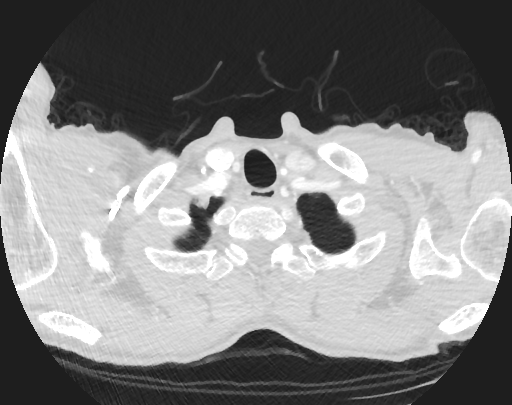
Thoracic CT, contrast-enhanced, series of six axial images, cranial to caudal, lung window.
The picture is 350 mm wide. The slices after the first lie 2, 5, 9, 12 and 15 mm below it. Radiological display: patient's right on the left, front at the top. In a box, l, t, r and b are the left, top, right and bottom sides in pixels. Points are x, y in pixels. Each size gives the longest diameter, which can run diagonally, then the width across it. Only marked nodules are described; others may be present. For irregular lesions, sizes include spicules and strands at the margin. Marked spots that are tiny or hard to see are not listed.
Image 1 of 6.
Nodule in the right upper zone, about 14 by 11 mm. It lies within l=193, t=194, r=211, b=209.
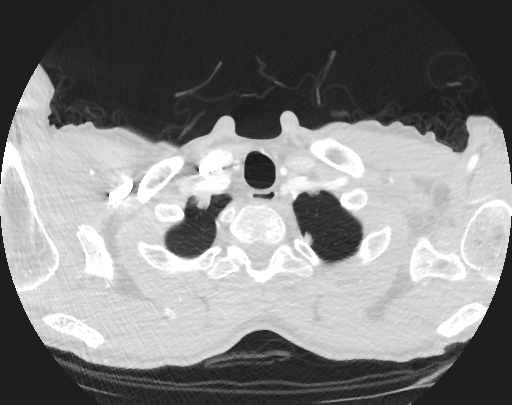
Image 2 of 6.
Three nodules are seen on this slice. (1) 14 by 13 mm nodule in the upper zone of the right lung, within l=194, t=192, r=212, b=210. (2) 11 by 7 mm nodule in the left upper zone, posterior, abutting the mediastinal or hilar structures, within l=304, t=230, r=314, b=245. (3) 9 by 4 mm nodule in the upper zone of the left lung, within l=307, t=190, r=320, b=195.
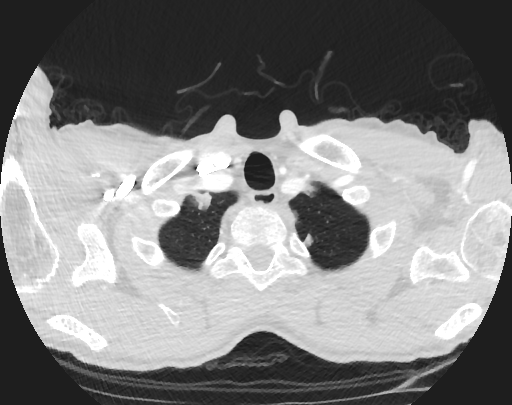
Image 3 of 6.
At least four nodules are seen on this slice. (1) 16 by 14 mm nodule in the upper zone of the right lung, within l=191, t=192, r=212, b=211. (2) 10 by 4 mm cluster of touching nodules or irregular nodule in the upper zone of the left lung, within l=292, t=209, r=298, b=222. (3) 9 by 7 mm nodule in the upper zone of the left lung, posteriorly, abutting the mediastinal or hilar structures, within l=304, t=234, r=314, b=247. (4) Nodule, 10 by 7 mm, in the upper zone of the left lung, against the mediastinum or hilum, within l=303, t=185, r=317, b=195.
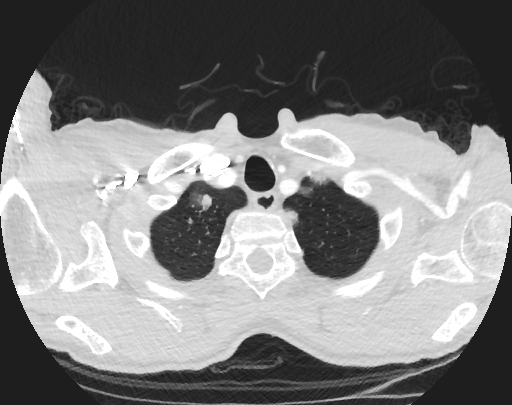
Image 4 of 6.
This slice shows at least five nodules. (1) Nodule, 4 mm, in the upper zone of the right lung, at (190, 221). (2) Nodule, 12 by 9 mm, in the upper zone of the right lung, within l=200, t=194, r=212, b=211. (3) Nodule, 15 by 7 mm, in the left upper zone, abutting the mediastinal or hilar structures, within l=285, t=208, r=298, b=227. (4) 12 by 8 mm nodule in the left upper zone, against the mediastinum or hilum, within l=296, t=187, r=312, b=196. (5) Nodule, 16 by 9 mm, in the left upper zone, anteriorly, in contact with the chest wall pleura, within l=309, t=172, r=331, b=185.
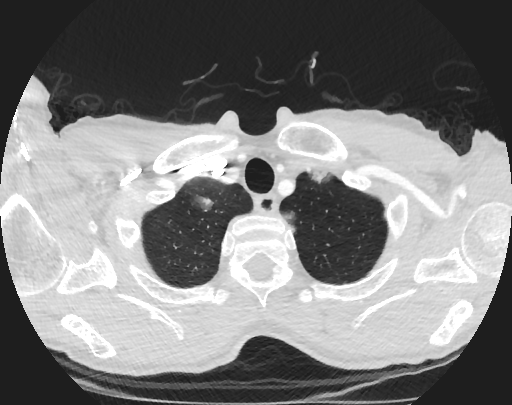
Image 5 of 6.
At least three nodules are seen on this slice. (1) 14 by 9 mm nodule in the right upper zone, within l=195, t=197, r=213, b=210. (2) Cluster of touching nodules or irregular nodule, 18 by 9 mm, in the left upper zone, abutting the mediastinal or hilar structures, within l=280, t=209, r=296, b=233. (3) Nodule, 16 by 10 mm, in the left upper lung, anteriorly, abutting the pleura, within l=310, t=171, r=332, b=184.
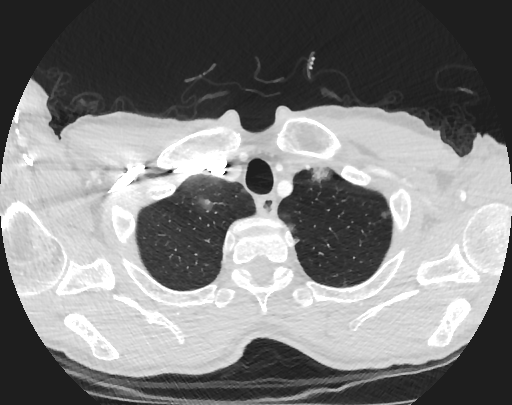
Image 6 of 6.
This slice shows at least four nodules. (1) Nodule, 6 by 4 mm, in the left upper zone, within l=287, t=224, r=295, b=230. (2) 4 mm nodule in the left upper lung, at (296, 240). (3) Nodule, 14 by 12 mm, in the left upper zone, anteriorly, abutting the pleura, within l=313, t=168, r=331, b=183. (4) 5 mm nodule in the left upper lung, against the costal pleura, within l=381, t=210, r=389, b=218.
Impression: These slices show multiple nodules in both lungs.